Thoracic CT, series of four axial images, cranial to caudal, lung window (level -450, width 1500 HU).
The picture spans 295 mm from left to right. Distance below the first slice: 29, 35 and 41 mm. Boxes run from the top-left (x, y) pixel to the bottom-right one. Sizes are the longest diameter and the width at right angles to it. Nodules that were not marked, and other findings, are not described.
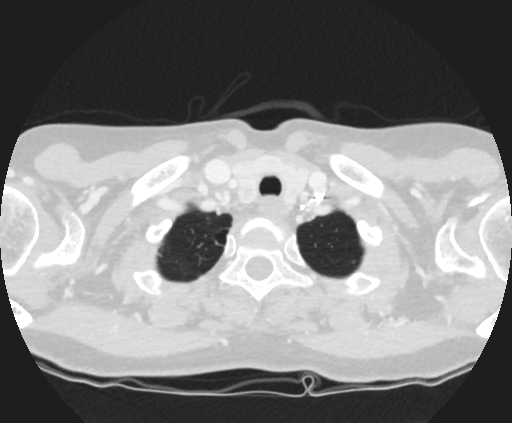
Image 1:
No nodule is recorded at this level.
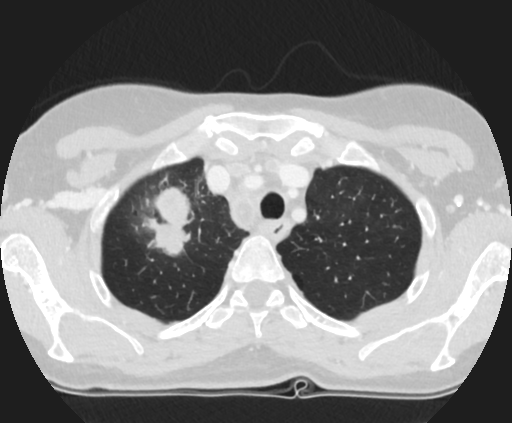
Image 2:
A solid mass is seen in the right upper lobe; it measures about 41 by 29 mm on this slice. It lies within (143, 187) to (191, 257).
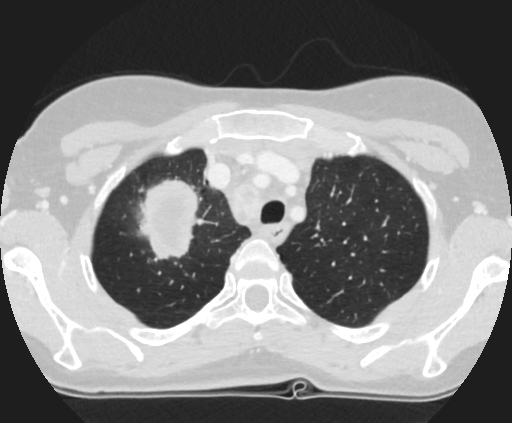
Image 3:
It measures about 48 by 36 mm on this slice. It lies within (137, 179) to (198, 259).
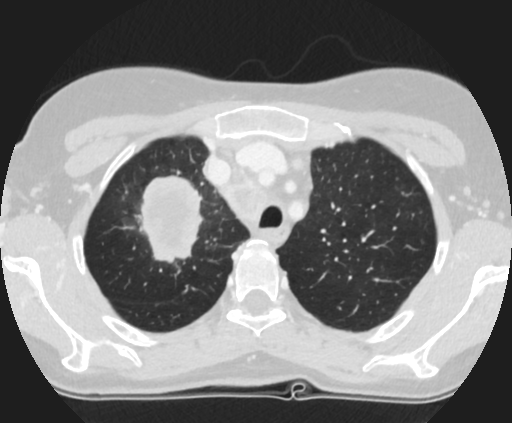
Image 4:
At this level it is about 51 by 40 mm. It is dense throughout, with no ground-glass part. It lies within (136, 175) to (203, 263).
Impression: Solid mass in the right upper lobe, up to 51 mm on these images.